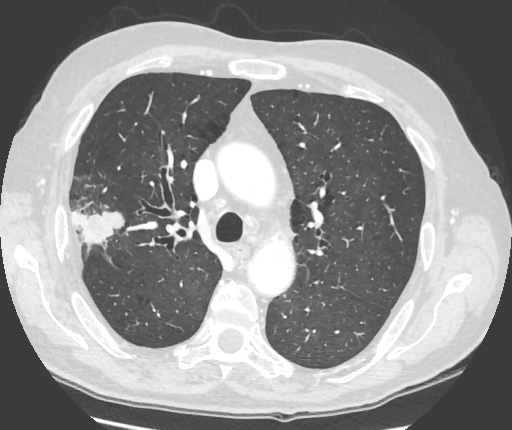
CT of the lungs, axial image through the upper lungs, lung window.
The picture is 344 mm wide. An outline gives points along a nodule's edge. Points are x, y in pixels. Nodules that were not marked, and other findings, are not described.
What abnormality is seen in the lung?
There is a solid lung mass in the right upper lobe, measuring about 37 by 31 mm.
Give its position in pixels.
Outline: (120, 211) (72, 213) (74, 227) (89, 250) (96, 244) (105, 248) (108, 238) (114, 235) (114, 230) (125, 224) (125, 218).